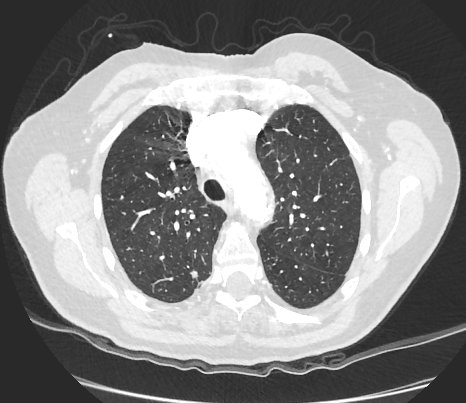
Thoracic CT, contrast-enhanced, transverse slice, lung window (level -550, width 1400 HU).
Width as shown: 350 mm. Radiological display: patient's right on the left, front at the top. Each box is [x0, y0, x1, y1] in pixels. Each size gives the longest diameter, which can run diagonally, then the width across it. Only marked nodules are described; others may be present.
There is a nodule in the upper zone of the right lung, posterior, measuring about 0.6 x 0.6 cm. Position: [191, 271, 198, 278].